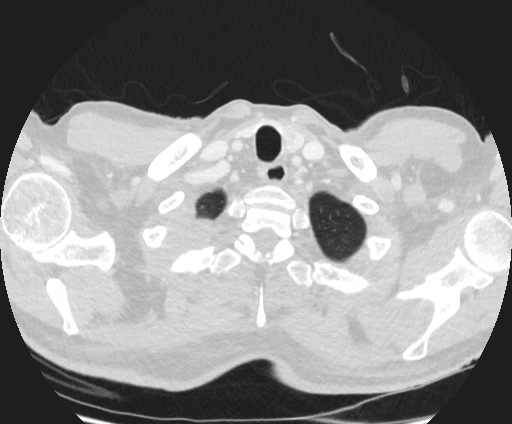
Chest CT with intravenous contrast, series of six axial images, cranial to caudal, lung window.
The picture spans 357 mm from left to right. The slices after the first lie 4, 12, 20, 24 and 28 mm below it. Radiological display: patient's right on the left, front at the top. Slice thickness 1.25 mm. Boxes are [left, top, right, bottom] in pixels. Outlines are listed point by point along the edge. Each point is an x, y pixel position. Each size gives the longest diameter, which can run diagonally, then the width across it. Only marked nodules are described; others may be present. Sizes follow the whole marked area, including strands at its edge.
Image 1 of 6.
Solid lung mass in the right apical lung, posteriorly, about 36 by 33 mm. Its bounding box is [169, 197, 216, 247].
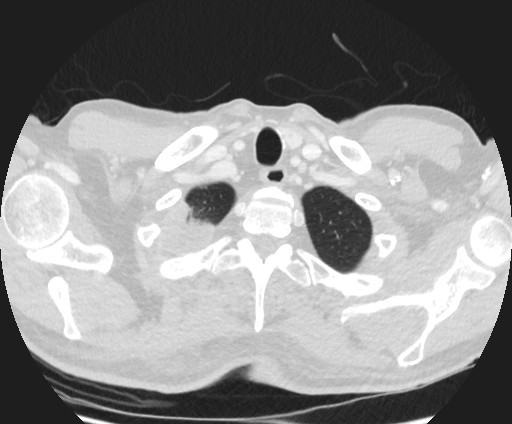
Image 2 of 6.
There is a solid lung mass in the apical zone of the right lung, posteriorly, measuring about 38 by 35 mm. Location on the image: [163, 199, 213, 251].
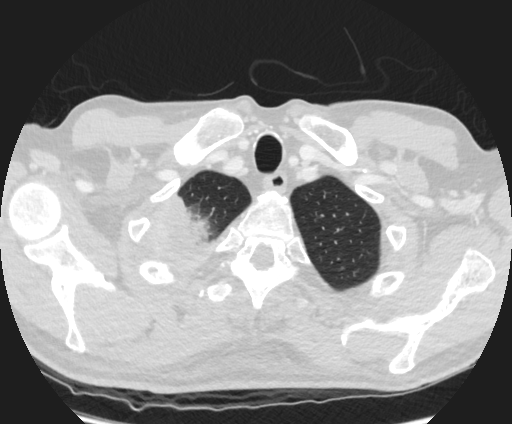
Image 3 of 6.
There is a solid lung mass in the right apical lung, posteriorly, measuring about 48 by 44 mm. Location on the image: [152, 194, 213, 262].
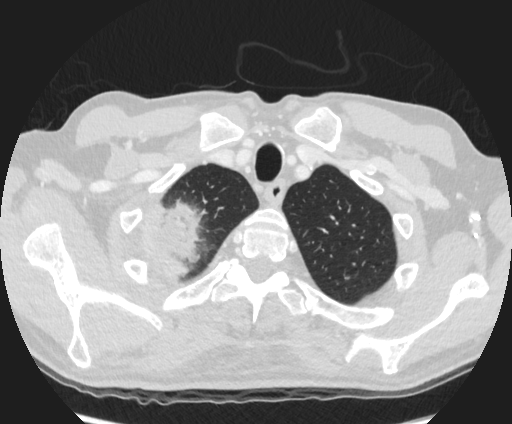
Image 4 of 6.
This slice shows a solid lung mass of about 58 by 42 mm in the right apical lung, posteriorly. It is of uniform soft-tissue density and hides the vessels within it. It lies within [143, 201, 199, 282].
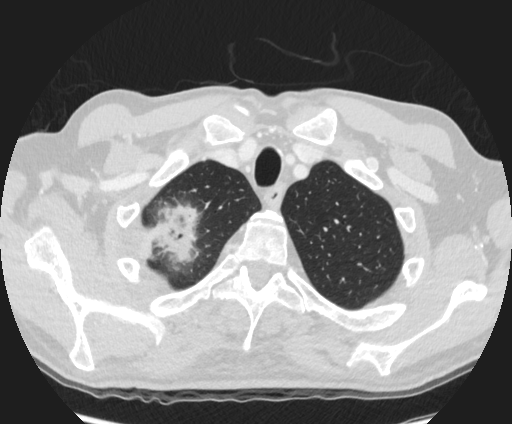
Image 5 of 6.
There is a solid lung mass in the apical zone of the right lung, posteriorly, measuring about 51 by 48 mm. Its bounding box is [133, 207, 195, 265].
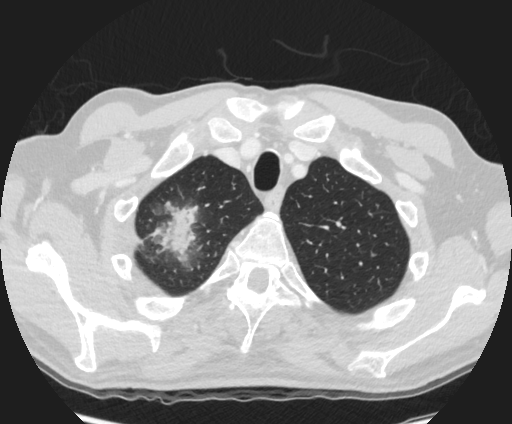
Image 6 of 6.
Two lesions are seen on this slice. (1) Solid lung mass, 33 by 15 mm, in the right apical lung, posterior, outline 135,213 124,232 124,243 133,260 136,248 139,245 142,245 144,241 138,239 135,236. (2) Solid lung mass, 42 by 39 mm, in the right apical zone, posterior, within [148, 204, 197, 261].
IMPRESSION: Multiple pulmonary lesions in the right lung.